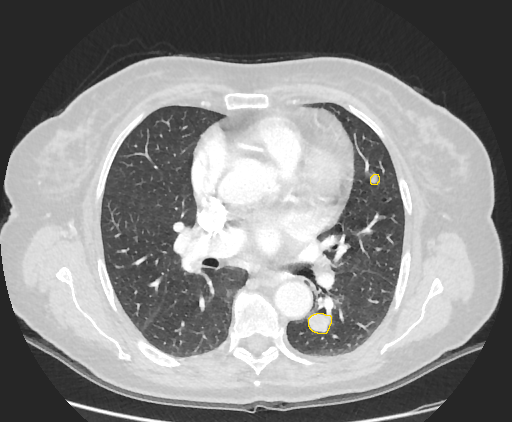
CT of the chest, transverse slice, lung window.
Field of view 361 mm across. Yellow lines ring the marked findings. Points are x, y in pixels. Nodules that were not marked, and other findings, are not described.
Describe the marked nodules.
There are two pulmonary nodules on this slice. (1) Nodule, 16 x 14 mm, in the left mid zone, posterior, at (319, 323). (2) Nodule, 7 x 5 mm, in the left mid zone, at (375, 178).